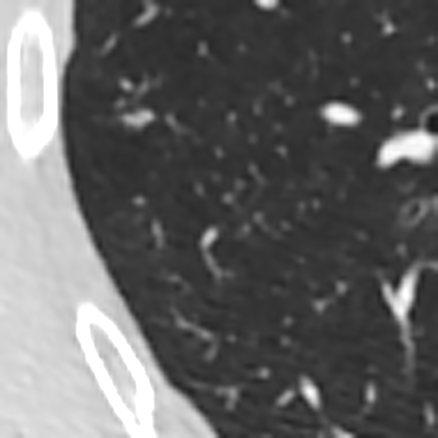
Chest CT, targeted axial slice, lung window settings.
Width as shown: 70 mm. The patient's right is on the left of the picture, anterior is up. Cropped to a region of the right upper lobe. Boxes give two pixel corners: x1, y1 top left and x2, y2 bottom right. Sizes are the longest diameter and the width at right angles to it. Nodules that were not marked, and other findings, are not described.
There is a pulmonary nodule in the right upper lobe, measuring about 4 mm. This slice passes near its lower edge. It lies within x1=129 y1=111 x2=154 y2=128.